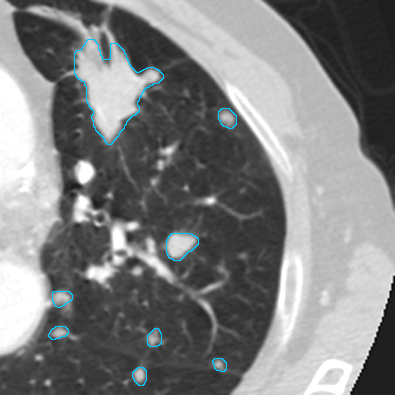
CT of the chest, magnified axial slice, lung window settings.
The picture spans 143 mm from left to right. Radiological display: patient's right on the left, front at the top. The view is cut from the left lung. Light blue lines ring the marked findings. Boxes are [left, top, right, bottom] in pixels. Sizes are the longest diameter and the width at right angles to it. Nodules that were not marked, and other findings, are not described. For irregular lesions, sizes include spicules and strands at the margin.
Findings: At least eight lesions are seen on this slice. (1) 6 x 3 mm nodule in the left lung, within [50, 328, 66, 337]. (2) Solid nodule, 6 mm, in the left lung, within [54, 293, 70, 305]. (3) Irregular mass or group of merging nodules, 38 x 30 mm, in the left lung, within [76, 41, 161, 142]. (4) Nodule, 5 mm, in the left lung, within [134, 369, 144, 383]. (5) Nodule, 6 x 4 mm, in the left lung, surrounded by aerated lung, within [149, 330, 159, 344]. (6) Solid nodule, 11 x 8 mm, in the left lung, within [168, 235, 196, 258]. (7) Nodule, 5 x 3 mm, in the left lung, peripheral, within [214, 360, 224, 369]. (8) 7 x 5 mm nodule in the left lung, against the costal pleura, within [220, 110, 234, 126].
Impression: Multiple pulmonary lesions, up to 38 mm here.